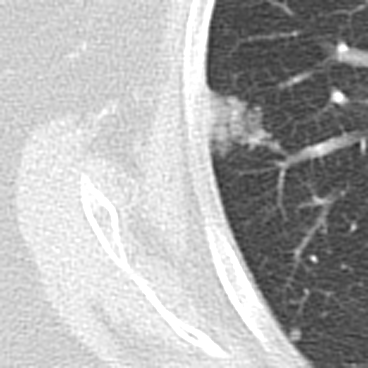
CT of the lungs, magnified transverse slice, lung window settings.
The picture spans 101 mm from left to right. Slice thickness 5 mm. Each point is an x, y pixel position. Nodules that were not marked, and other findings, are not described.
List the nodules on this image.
This slice shows two pulmonary nodules. (1) 21 x 18 mm solid nodule, in contact with the chest wall pleura, at (233, 125). (2) 5 mm nodule, against the costal pleura, at (296, 334).